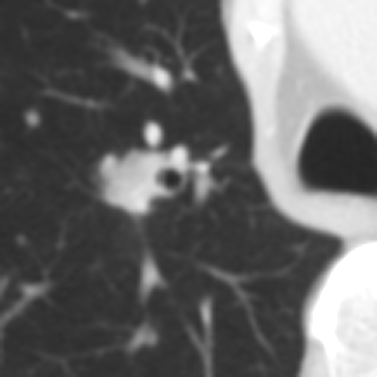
Thoracic CT, enlarged axial slice, lung window settings.
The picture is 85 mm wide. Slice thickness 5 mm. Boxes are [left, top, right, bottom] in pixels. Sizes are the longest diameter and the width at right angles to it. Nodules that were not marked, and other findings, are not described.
{"findings": "This slice shows two pulmonary nodules. (1) Nodule, 4 mm, away from the chest wall, within [24, 111, 40, 127]. (2) 17 x 15 mm solid nodule, surrounded by aerated lung, within [100, 152, 162, 213].", "impression": "Multiple pulmonary nodules, up to 17 mm here."}